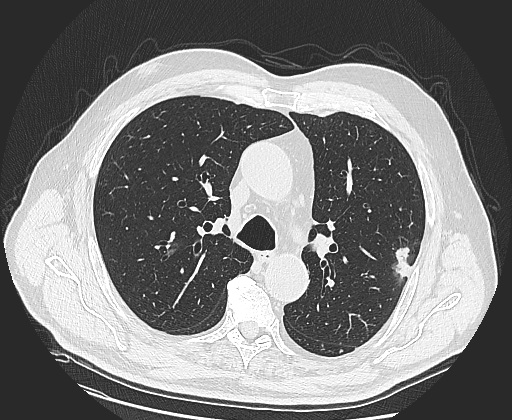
Chest CT, transverse slice, lung window (level -550, width 1400 HU).
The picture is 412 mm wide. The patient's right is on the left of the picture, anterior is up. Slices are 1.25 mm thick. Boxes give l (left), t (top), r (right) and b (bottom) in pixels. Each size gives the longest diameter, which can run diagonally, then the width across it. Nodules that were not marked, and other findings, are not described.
There is a nodule in the left lung, abutting the pleura, measuring about 2.7 x 1.5 cm. Position: l=395, t=246, r=410, b=278.